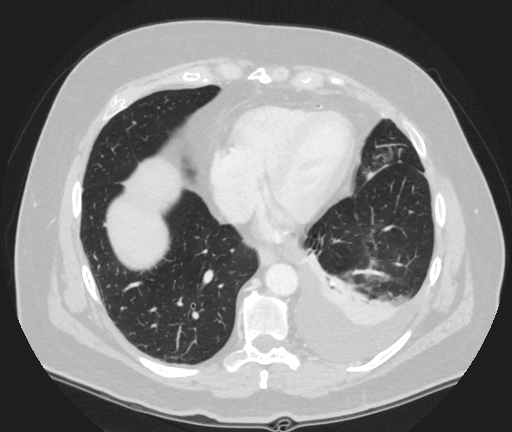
CT of the chest with intravenous contrast, axial slice, lung window settings.
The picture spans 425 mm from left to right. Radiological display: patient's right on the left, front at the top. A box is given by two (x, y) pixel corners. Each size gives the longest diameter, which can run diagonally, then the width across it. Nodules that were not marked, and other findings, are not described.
- Findings: A solid nodule is seen in the basal zone of the left lung, away from the chest wall; it measures about 8 by 6 mm on this slice.
- Appearance: It is dense throughout, with no ground-glass part.
- Position: Its bounding box is (367, 172)-(374, 179).